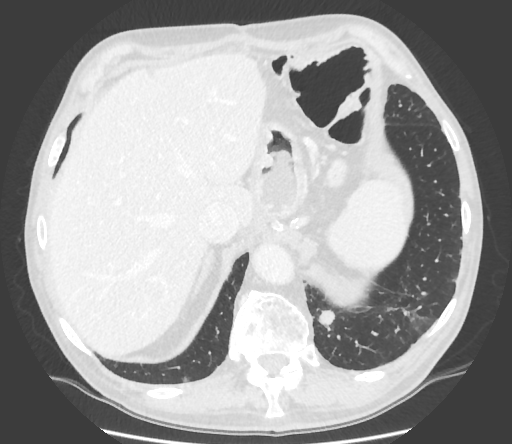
Thoracic CT, an overview slice, then enlarged views.
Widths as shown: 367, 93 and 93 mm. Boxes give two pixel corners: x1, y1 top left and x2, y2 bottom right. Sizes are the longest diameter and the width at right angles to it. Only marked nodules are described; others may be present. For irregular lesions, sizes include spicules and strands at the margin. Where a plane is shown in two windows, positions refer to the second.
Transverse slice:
Cluster of touching nodules or irregular nodule in the left lower lobe, posteriorly, about 16 by 12 mm. Its bounding box is x1=319 y1=310 x2=335 y2=331.
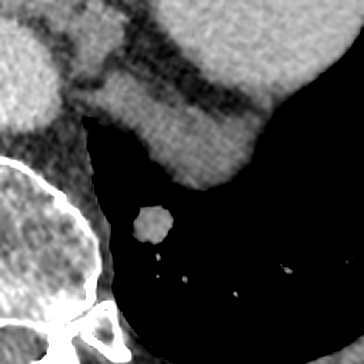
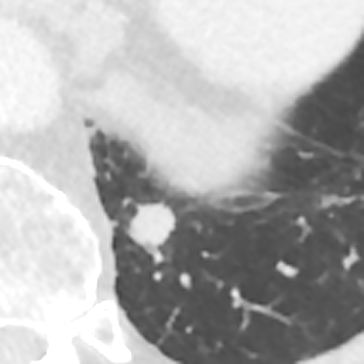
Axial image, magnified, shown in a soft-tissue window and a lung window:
This slice shows an irregular nodule or cluster of touching nodules of about 16 by 12 mm in the left lower lobe. It is of uniform soft-tissue density and hides the vessels within it. It is of soft-tissue attenuation, about 30 HU. Location on the image: x1=130 y1=203 x2=176 y2=264.
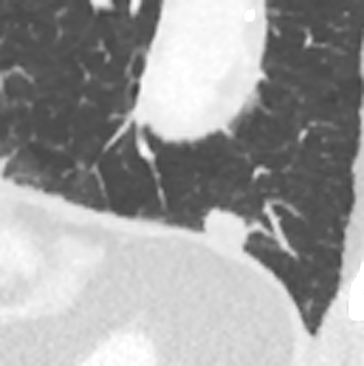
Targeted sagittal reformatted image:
This plane shows a solid nodule of about 16 by 9 mm in the left lower lobe. Its bounding box is x1=203 y1=209 x2=264 y2=243.
Summary: Solid nodule in the left lower lobe, up to 16 mm on these images.